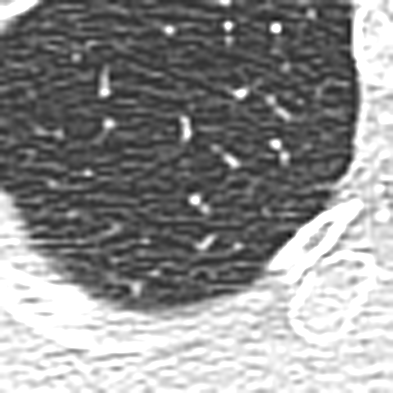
CT of the lungs, series of three magnified axial images, cranial to caudal, lung window settings.
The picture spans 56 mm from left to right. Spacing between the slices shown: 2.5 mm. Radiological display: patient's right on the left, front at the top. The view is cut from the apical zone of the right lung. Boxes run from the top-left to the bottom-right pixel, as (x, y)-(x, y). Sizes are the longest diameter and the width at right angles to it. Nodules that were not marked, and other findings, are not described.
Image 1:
Nodule in the apical zone of the right lung, about 4 mm. Position: (131, 276)-(148, 301).
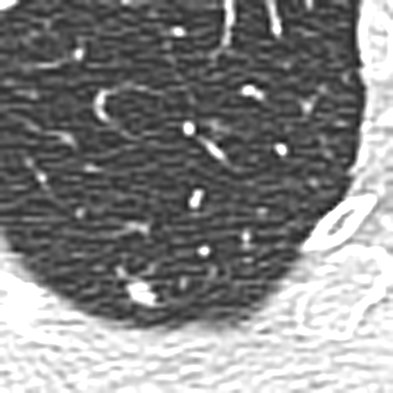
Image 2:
There is a nodule in the right apical lung, measuring about 4 mm. It lies within (131, 285)-(157, 306).
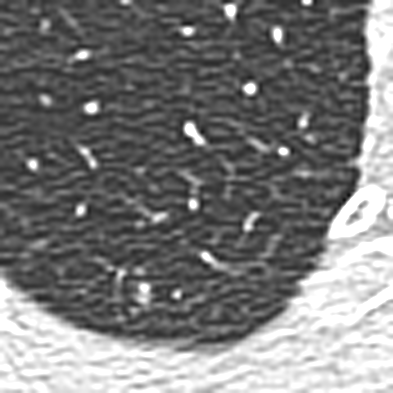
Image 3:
Nodule in the right apical lung, about 4 by 2 mm. Its bounding box is (137, 280)-(153, 306).
Impression: Nodule in the apical zone of the right lung. It is 4 mm at its widest and spans 6 mm craniocaudally.